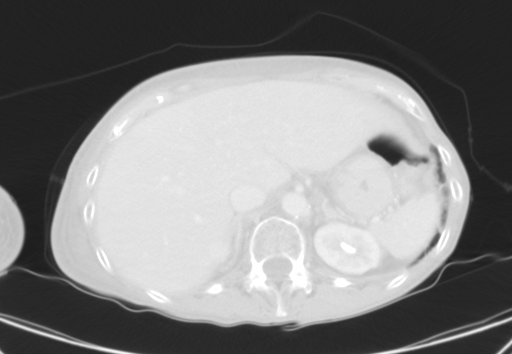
CT of the lungs, axial image, lung window settings.
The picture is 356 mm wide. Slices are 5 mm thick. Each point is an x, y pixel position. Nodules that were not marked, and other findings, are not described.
On this image: There is an elongated nodule in the left basal zone, measuring about 1.0 x 0.4 cm. It lies at (446, 200).
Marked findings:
Nodule in the basal zone of the left lung, 1.0 cm.